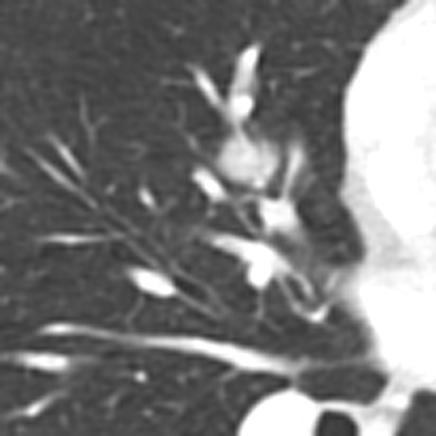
CT of the chest, six enlarged axial slices from top to bottom, lung window (level -600, width 1500 HU).
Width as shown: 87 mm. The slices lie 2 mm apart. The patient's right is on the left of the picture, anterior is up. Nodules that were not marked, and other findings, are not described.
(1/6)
This slice shows a solid nodule of about 12 by 10 mm in the lung.
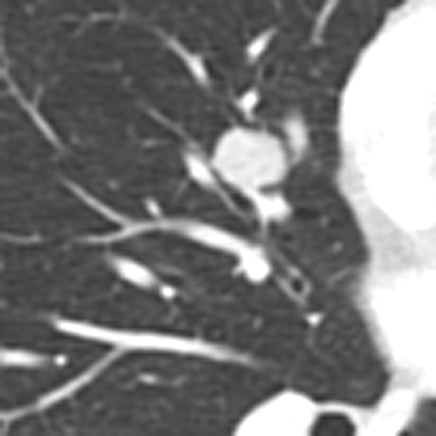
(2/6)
This slice shows a solid nodule of about 16 by 13 mm in the lung, away from the chest wall.
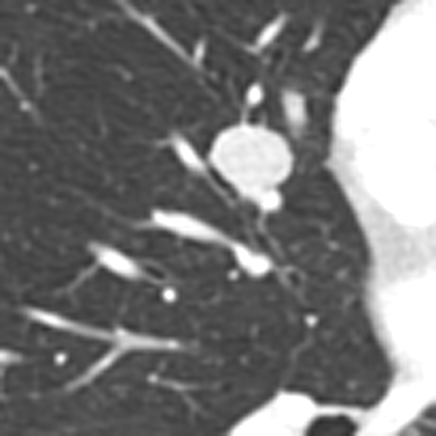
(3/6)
There is a solid nodule in the lung, surrounded by aerated lung, measuring about 16 by 13 mm.
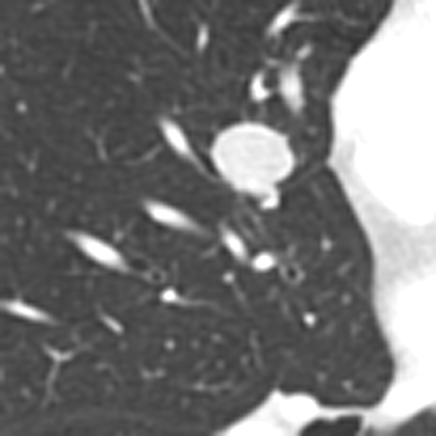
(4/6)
There is a solid nodule in the lung, surrounded by aerated lung, measuring about 16 by 14 mm. It is dense throughout, with no ground-glass part.
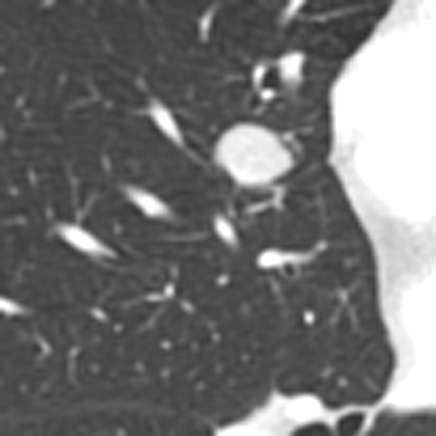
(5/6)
A solid nodule is seen in the lung, surrounded by aerated lung; it measures about 16 by 13 mm on this slice.
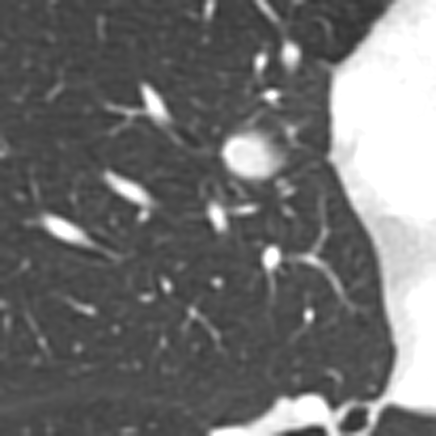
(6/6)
This slice shows a solid nodule of about 13 by 10 mm in the lung.
Impression: Solid nodule in the lung, up to 16 mm on these images.